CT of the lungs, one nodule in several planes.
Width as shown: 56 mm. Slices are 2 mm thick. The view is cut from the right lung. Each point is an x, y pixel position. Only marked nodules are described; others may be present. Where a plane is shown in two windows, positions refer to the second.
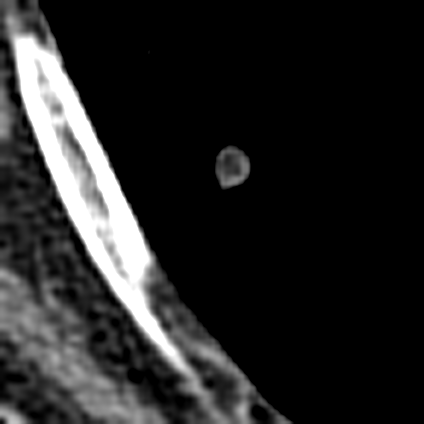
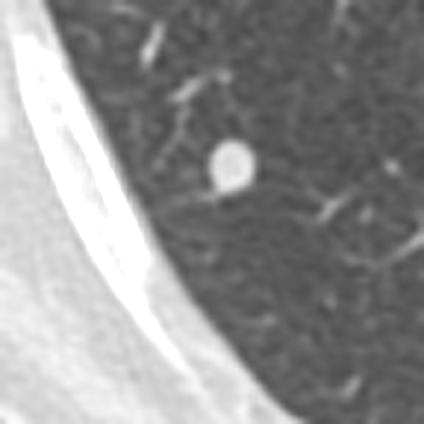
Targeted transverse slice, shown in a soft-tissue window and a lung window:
There is a solid nodule in the right lung, subpleural, measuring about 7 mm. It is of uniform soft-tissue density and hides the vessels within it. Position: (234, 169).
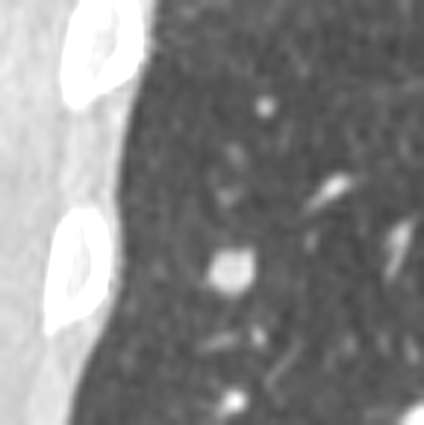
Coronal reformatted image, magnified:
Solid nodule in the right lung, about 6 mm. Location on the image: (233, 275).
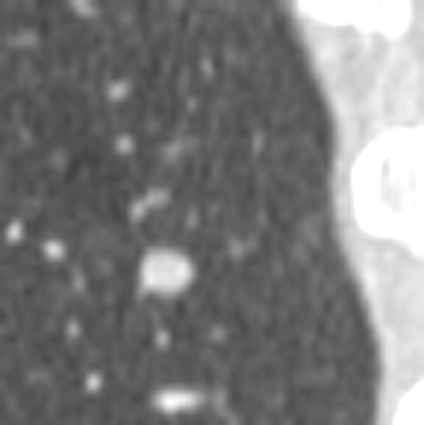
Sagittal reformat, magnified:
There is a round solid nodule in the right lung, measuring about 7 mm. Position: (167, 272).
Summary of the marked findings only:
Solid nodule in the right lung. It measures 7 mm on its widest slice and 6 mm from top to bottom, volume about 160 mm³.